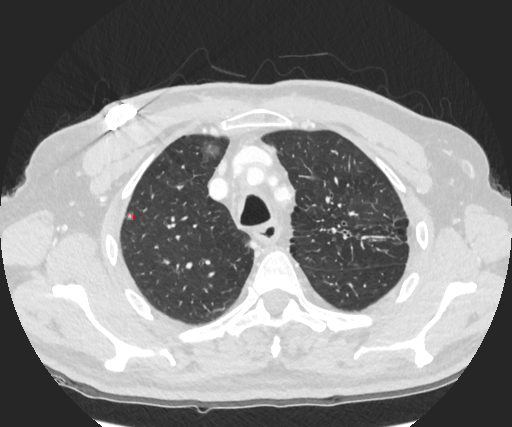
Chest CT with intravenous contrast, axial image, lung window (level -500, width 1500 HU).
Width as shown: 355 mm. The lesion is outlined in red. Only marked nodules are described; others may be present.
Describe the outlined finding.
There is a nodule in the right upper zone, measuring about 0.4 x 0.3 cm.